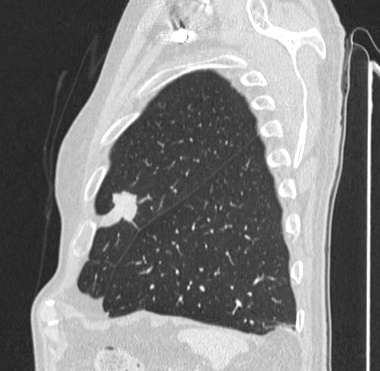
CT of the lungs with intravenous contrast, sagittal reconstruction, lung window.
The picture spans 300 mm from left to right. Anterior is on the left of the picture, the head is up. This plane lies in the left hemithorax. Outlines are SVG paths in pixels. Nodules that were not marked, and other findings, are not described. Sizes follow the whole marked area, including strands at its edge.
There is a lobulated or irregular solid nodule in the left mid zone, anterior, measuring about 3.6 x 2.4 cm. Its outline runs through M135 197L127 192H123L120 195H113L115 207L101 219L99 225L108 226L121 216L131 219L136 208L134 204Z.